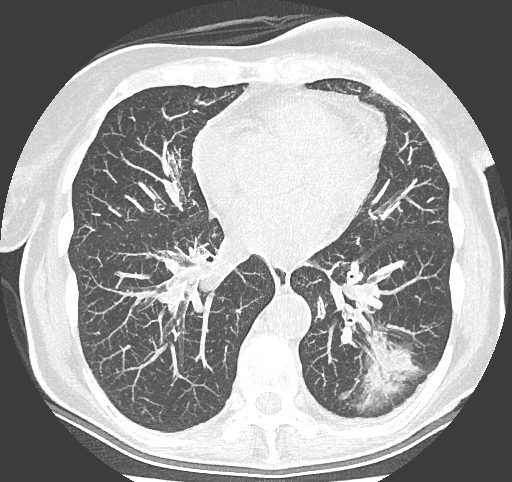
Chest CT, 9 mm axial MIP, lung window.
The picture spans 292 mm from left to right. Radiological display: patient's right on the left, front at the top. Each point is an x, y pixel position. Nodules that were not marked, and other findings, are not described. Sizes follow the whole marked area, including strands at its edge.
On this image: Mass in the left lung, posterior, about 52 by 36 mm. Location on the image: (388, 369).
IMPRESSION: 52 mm mass in the left lung.